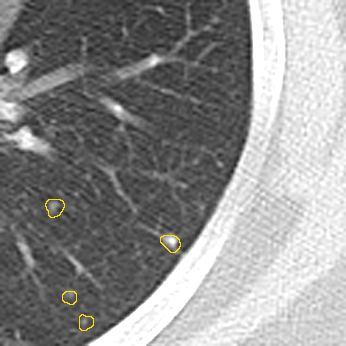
CT of the lungs, magnified axial image, lung window settings.
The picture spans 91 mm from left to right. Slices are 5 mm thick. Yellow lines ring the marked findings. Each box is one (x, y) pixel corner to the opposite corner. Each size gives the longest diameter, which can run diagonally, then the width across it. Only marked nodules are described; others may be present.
{"findings": "Four nodules are seen on this slice. (1) Nodule, 0.4 x 0.4 cm, surrounded by aerated lung, within (47, 201) to (62, 215). (2) Nodule, 0.3 x 0.3 cm, within (64, 293) to (74, 302). (3) Nodule, 0.3 x 0.3 cm, peripheral, within (81, 316) to (91, 328). (4) 0.5 x 0.3 cm nodule, within (162, 237) to (178, 250).", "impression": "Four pulmonary nodules, the largest 0.5 cm on this slice."}